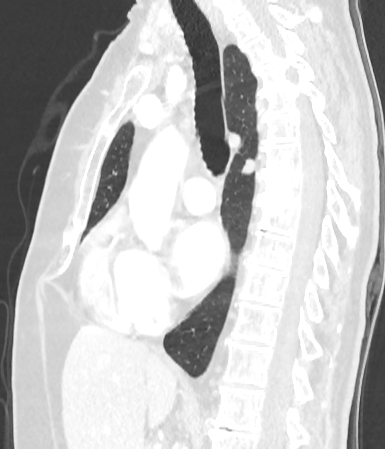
Thoracic CT with intravenous contrast, sagittal reformat, lung window.
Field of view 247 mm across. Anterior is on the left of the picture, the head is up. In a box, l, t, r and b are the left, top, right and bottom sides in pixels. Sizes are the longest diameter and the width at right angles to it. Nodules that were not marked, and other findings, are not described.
{"findings": "Oval solid lesion in the lung, about 1.1 x 0.8 cm.", "appearance": "It is dense throughout, with no ground-glass part.", "position": "l=242, t=159, r=254, b=174.", "impression": "1.1 cm solid lesion in the lung."}